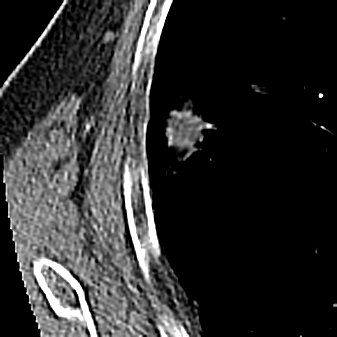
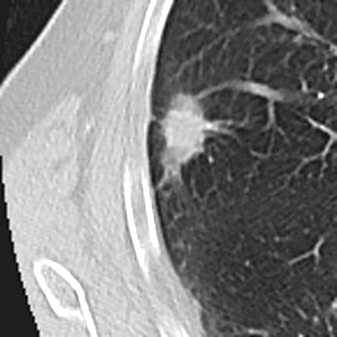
Chest CT, magnified axial image, shown in a soft-tissue window and a lung window.
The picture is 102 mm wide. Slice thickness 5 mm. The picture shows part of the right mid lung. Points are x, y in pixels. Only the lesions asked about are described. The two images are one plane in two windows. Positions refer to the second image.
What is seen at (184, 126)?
Solid nodule in the right mid lung, about 2.1 x 1.4 cm.